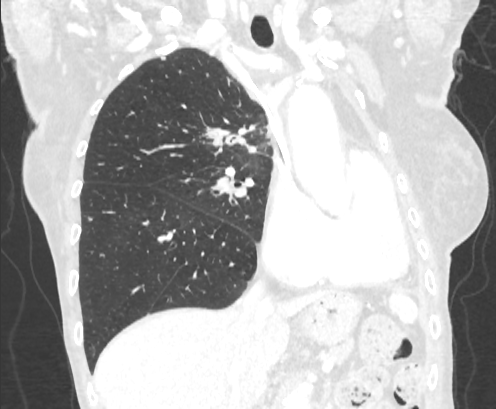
CT of the chest, contrast-enhanced, coronal reformatted image, lung window.
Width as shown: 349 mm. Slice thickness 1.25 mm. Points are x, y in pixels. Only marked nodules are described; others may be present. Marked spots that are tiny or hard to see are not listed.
A nodule is seen in the right lung; it measures about 3 mm on this plane. It lies at (162, 58).